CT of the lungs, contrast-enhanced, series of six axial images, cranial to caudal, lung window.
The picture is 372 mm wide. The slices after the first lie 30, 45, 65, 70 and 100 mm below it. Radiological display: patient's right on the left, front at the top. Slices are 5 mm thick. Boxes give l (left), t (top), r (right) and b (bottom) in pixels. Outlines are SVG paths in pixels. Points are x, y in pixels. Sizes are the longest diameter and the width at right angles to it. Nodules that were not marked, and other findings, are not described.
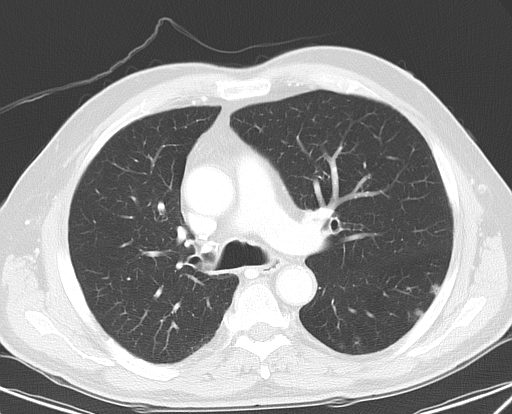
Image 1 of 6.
This slice shows two pulmonary nodules. (1) Nodule, 6 mm, in the left lung, posteriorly, within l=414, t=309, r=422, b=316. (2) 7 mm nodule in the left lung, posterior, within l=431, t=285, r=438, b=293.
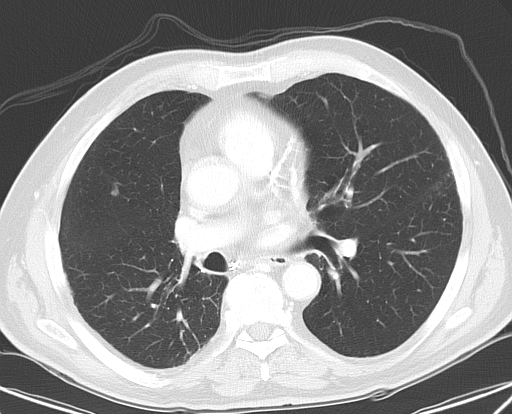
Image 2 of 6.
There is a nodule in the right lung, surrounded by aerated lung, measuring about 6 mm. It lies within l=111, t=188, r=119, b=196.
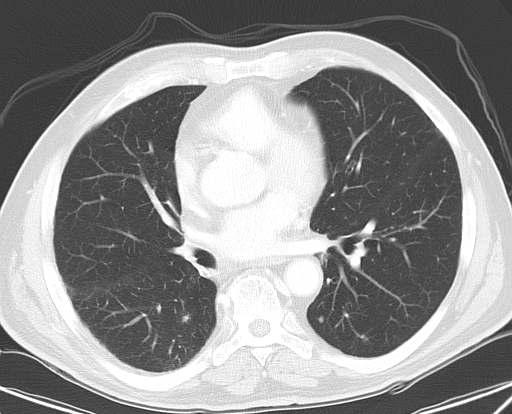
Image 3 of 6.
There is a nodule in the left lung, posteriorly, measuring about 5 mm. Location on the image: (322, 319).
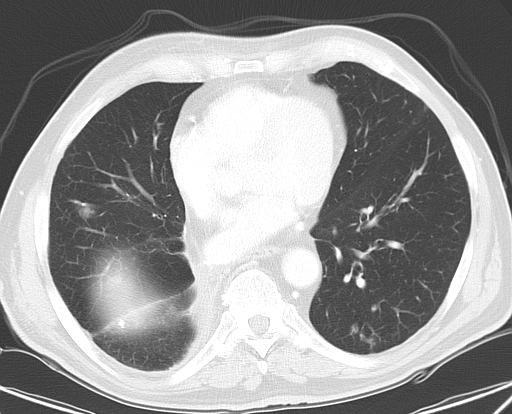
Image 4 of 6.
This slice shows at least four nodules. (1) Solid nodule, 10 x 10 mm, in the right lung, within l=78, t=207, r=91, b=220. (2) 8 x 5 mm nodule in the left lower zone, posterior, within l=352, t=323, r=358, b=333. (3) 6 mm irregular nodule or cluster of touching nodules in the left lower zone, posterior, subpleural, outline M360 334V338H366L370 344L374 343V339H367L364 337V335Z. (4) 6 x 4 mm nodule in the left lower zone, posterior, within l=372, t=304, r=378, b=311.
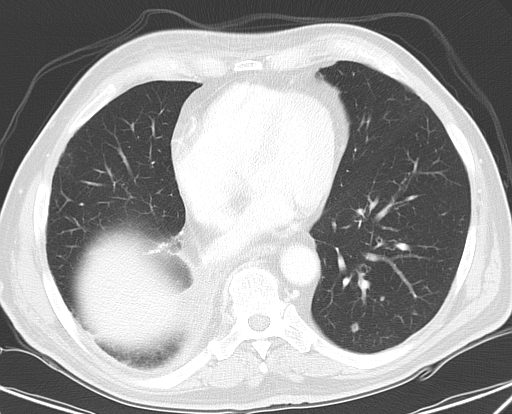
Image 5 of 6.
A nodule is seen in the left lower zone, posteriorly; it measures about 7 mm on this slice. Position: l=352, t=323, r=359, b=332.
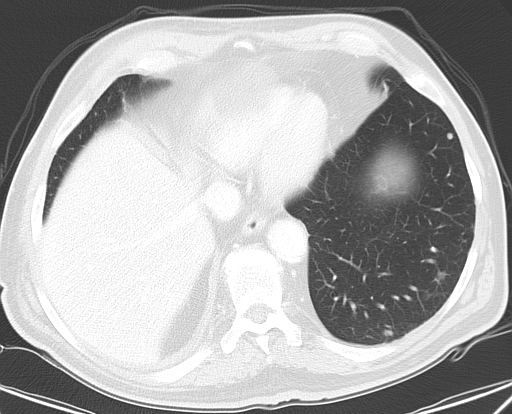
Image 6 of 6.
There are three pulmonary nodules on this slice. (1) Nodule, 6 mm, in the left basal lung, posteriorly, peripheral, within l=385, t=330, r=392, b=336. (2) Nodule, 9 x 7 mm, in the left basal zone, posteriorly, close to the pleura, within l=438, t=271, r=447, b=280. (3) 6 mm nodule in the basal zone of the left lung, anteriorly, close to the pleura, within l=447, t=133, r=453, b=139.
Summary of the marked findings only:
Multiple pulmonary nodules in both lungs.